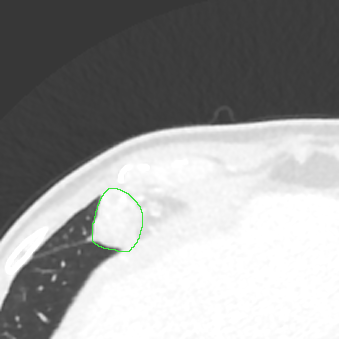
Chest CT, axial image, magnified, lung window settings.
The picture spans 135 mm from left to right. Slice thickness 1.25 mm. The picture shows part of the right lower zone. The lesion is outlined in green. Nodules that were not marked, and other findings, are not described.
Description: Solid nodule in the right lower zone, about 25 by 21 mm. It is dense throughout, with no ground-glass part.